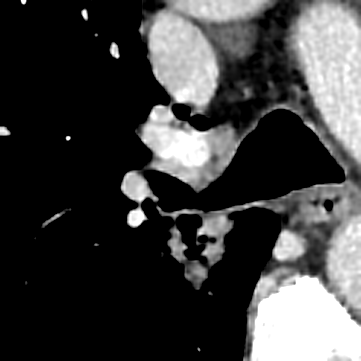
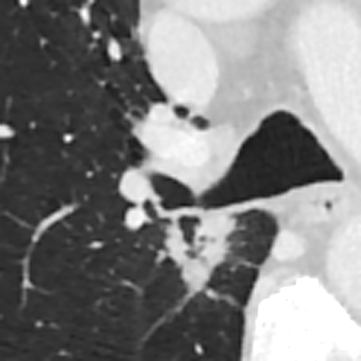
CT of the chest, targeted transverse slice, shown in a soft-tissue window and a lung window.
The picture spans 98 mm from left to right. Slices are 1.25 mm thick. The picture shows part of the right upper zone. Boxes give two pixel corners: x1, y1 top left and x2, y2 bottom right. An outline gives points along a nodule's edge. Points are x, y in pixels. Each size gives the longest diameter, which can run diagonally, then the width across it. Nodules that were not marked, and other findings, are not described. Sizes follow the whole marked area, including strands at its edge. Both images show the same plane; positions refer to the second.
FINDINGS: This slice shows at least two nodules. (1) Irregular nodule or cluster of touching nodules, 18 x 7 mm, in the right upper lung, outline 173,227 169,231 172,254 183,266 187,281 199,290 206,282 206,270 201,262 184,255 187,247 178,227. (2) Irregular nodule or cluster of touching nodules, 14 x 9 mm, in the right upper lung, within x1=199 y1=215 x2=232 y2=266.
Impression: Multiple pulmonary nodules, up to 18 mm here.